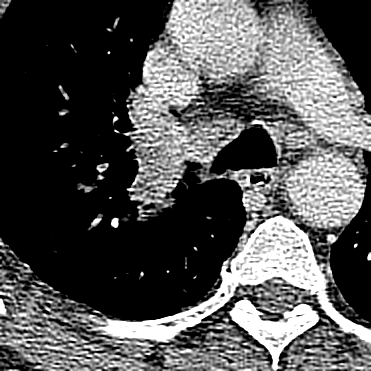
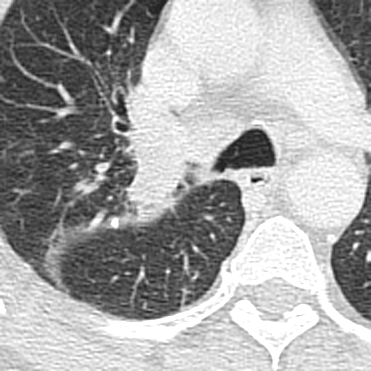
CT of the lungs, enlarged axial image, mediastinal window, then lung window.
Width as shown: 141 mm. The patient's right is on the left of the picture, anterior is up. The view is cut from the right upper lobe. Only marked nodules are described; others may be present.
Findings: Solid mass in the right upper lobe, against the mediastinum or hilum, about 4.6 x 3.0 cm. It is of uniform soft-tissue density and hides the vessels within it. It is of soft-tissue attenuation, about 80 HU.
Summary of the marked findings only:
Solid mass in the right upper lobe, 4.6 cm.